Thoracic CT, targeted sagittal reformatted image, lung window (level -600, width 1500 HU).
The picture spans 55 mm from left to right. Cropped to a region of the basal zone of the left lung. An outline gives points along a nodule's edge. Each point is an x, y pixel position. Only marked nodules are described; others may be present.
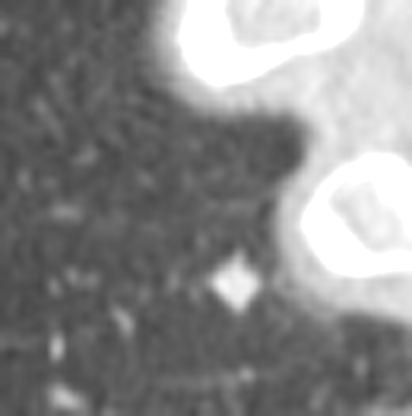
- Findings: There is a solid nodule in the basal zone of the left lung, measuring about 0.8 x 0.6 cm.
- Position: Its outline runs through 233,253 216,279 224,301 243,310 261,277 243,254.